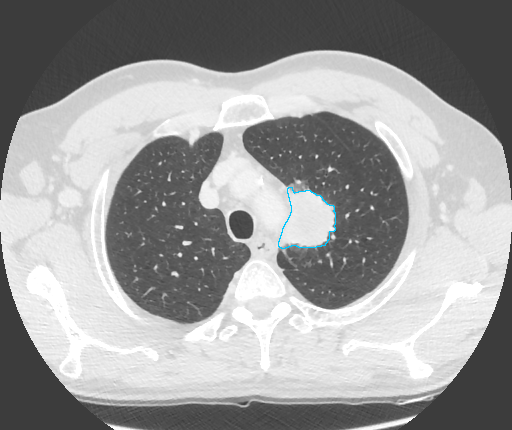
CT of the chest, contrast-enhanced, axial slice, lung window.
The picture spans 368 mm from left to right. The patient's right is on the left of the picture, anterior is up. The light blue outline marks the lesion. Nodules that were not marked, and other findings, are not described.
FINDINGS: Solid mass in the left upper zone, abutting the mediastinal or hilar structures, about 4.8 x 4.8 cm. It is of uniform soft-tissue density and hides the vessels within it.
Conclusion: Left upper zone: solid mass, 4.8 cm.